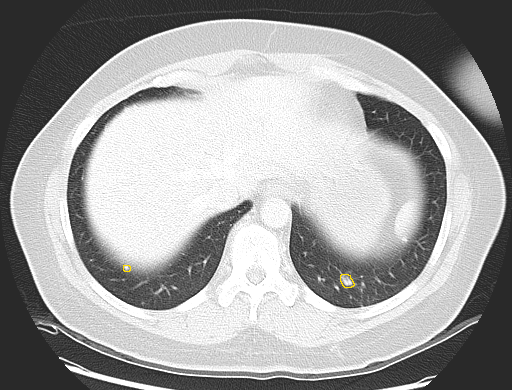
Chest CT, contrast-enhanced, axial image, lung window.
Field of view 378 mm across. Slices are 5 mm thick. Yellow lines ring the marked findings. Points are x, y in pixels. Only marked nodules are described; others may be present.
There are two pulmonary nodules on this slice. (1) Nodule, 5 mm, in the basal zone of the right lung, posteriorly, at (126, 268). (2) 11 x 8 mm nodule in the left basal lung, posterior, surrounded by aerated lung, at (347, 282).